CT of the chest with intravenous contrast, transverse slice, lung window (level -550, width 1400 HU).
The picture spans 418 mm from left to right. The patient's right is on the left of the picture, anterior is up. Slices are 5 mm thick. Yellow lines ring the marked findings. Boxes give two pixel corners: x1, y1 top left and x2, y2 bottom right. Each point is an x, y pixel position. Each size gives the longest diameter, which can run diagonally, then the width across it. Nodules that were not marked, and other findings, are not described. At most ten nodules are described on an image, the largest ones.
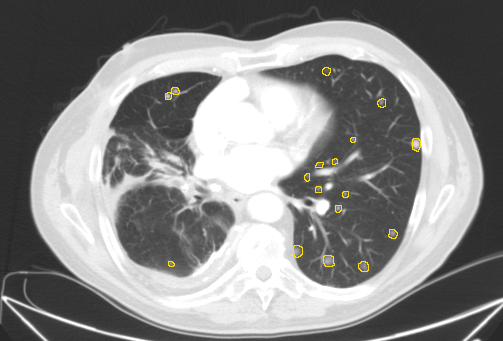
{"findings": "This slice shows many nodules. (1) 5 mm nodule in the right lung, anteriorly, at (168, 96). (2) Nodule, 6 mm, in the right lung, anterior, within x1=172 y1=88 x2=178 y2=93. (3) Nodule, 9 x 7 mm, in the left mid lung, posteriorly, within x1=294 y1=246 x2=301 y2=256. (4) Nodule, 6 mm, in the left mid lung, anterior, within x1=323 y1=68 x2=329 y2=74. (5) 10 x 9 mm solid nodule in the left lung, posterior, within x1=324 y1=256 x2=333 y2=265. (6) Nodule, 5 mm, in the left mid lung, away from the chest wall, at (338, 208). (7) 8 mm nodule in the left mid lung, posteriorly, within x1=359 y1=262 x2=367 y2=270. (8) Nodule, 6 mm, in the left mid lung, anterior, away from the chest wall, within x1=378 y1=99 x2=384 y2=106. (9) 7 mm nodule in the mid zone of the left lung, posteriorly, close to the pleura, within x1=389 y1=230 x2=396 y2=237. (10) Nodule, 10 x 7 mm, in the left mid lung, abutting the pleura, within x1=413 y1=139 x2=419 y2=150.", "impression": "Multiple pulmonary nodules in both lungs, up to 10 mm here."}